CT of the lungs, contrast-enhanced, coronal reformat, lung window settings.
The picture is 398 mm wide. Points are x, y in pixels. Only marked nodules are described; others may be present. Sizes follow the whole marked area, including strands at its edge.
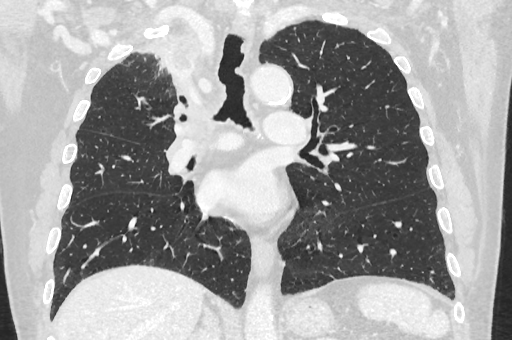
On this image: A lobulated or irregular solid mass is seen in the right apical zone; it measures about 54 x 39 mm on this plane. Location on the image: (180, 61).